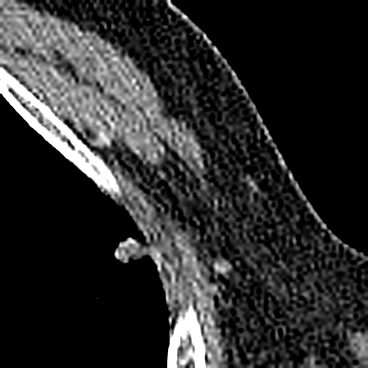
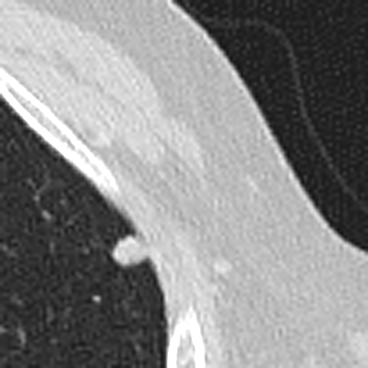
Thoracic CT, magnified axial image, shown in a soft-tissue window and a lung window.
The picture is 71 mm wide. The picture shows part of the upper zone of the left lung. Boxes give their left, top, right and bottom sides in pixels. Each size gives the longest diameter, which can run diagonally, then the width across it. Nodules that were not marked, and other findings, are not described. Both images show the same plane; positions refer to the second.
Description: There is a rounded solid lung nodule in the left upper lung, abutting the pleura, measuring about 7 mm. Its bounding box is left=111, top=232, right=149, bottom=271.
IMPRESSION: Solid lung nodule in the upper zone of the left lung, 7 mm.